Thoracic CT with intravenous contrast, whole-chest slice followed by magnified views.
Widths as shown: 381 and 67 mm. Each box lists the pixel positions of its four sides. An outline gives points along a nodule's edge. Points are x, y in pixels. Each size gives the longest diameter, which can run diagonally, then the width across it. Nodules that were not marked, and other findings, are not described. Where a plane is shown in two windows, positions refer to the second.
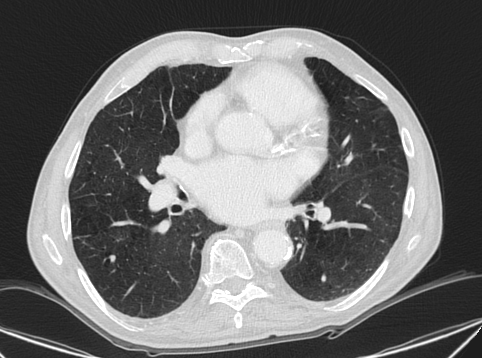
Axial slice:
A nodule is seen in the right lung, posterior, surrounded by aerated lung; it measures about 7 mm on this slice. Position: left=109, top=255, right=116, bottom=263.
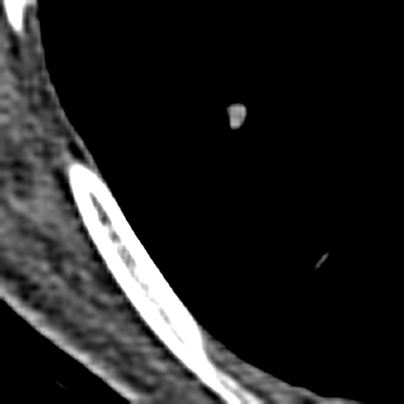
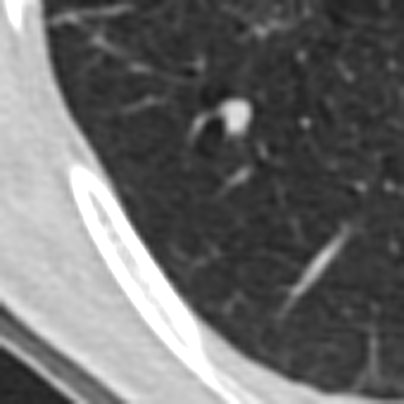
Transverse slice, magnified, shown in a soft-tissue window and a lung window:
About 7 mm here. Its edge follows (226, 100) (219, 107) (224, 135) (240, 141) (255, 121) (255, 106) (248, 100).
Conclusion: Nodule in the right lung. It measures 7 mm on its widest slice and 6 mm from top to bottom, volume about 150 mm³.